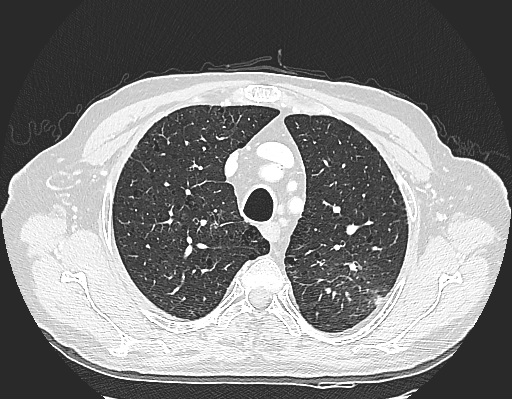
CT of the lungs with intravenous contrast, whole-chest slice followed by magnified views.
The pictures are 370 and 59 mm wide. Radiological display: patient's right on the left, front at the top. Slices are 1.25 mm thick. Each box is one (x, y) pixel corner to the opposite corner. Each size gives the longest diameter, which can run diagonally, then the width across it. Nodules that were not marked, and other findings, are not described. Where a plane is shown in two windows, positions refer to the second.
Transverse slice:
This slice shows a lung nodule of about 8 x 5 mm in the left upper zone, posteriorly, abutting the pleura. Its bounding box is (375, 295) to (382, 305).
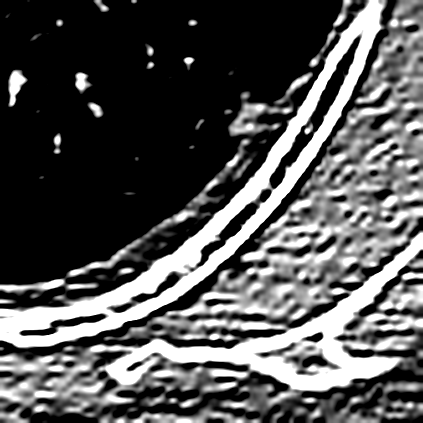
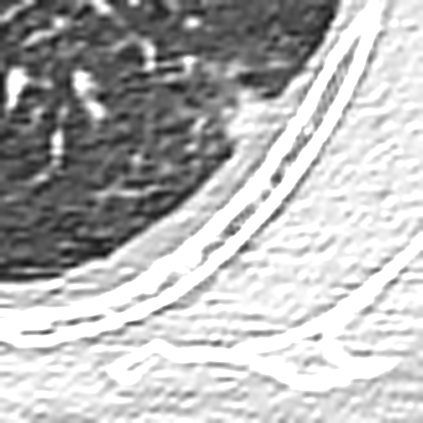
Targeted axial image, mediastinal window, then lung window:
This slice shows a lung nodule of about 8 x 5 mm in the upper zone of the left lung, against the costal pleura. Its bounding box is (227, 88) to (267, 143).
Impression: Lung nodule in the upper zone of the left lung, up to 8 mm on these images.